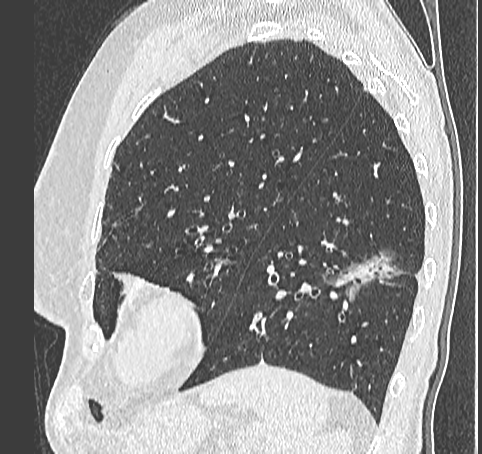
Thoracic CT, non-contrast, sagittal reconstruction, lung window settings.
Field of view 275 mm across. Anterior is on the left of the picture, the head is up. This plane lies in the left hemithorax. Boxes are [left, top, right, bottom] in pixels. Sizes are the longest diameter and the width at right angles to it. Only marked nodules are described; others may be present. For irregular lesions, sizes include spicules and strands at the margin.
An irregularly shaped part-solid lung mass is seen in the left lung, posteriorly; it measures about 39 x 17 mm on this plane. It lies within [332, 252, 400, 282].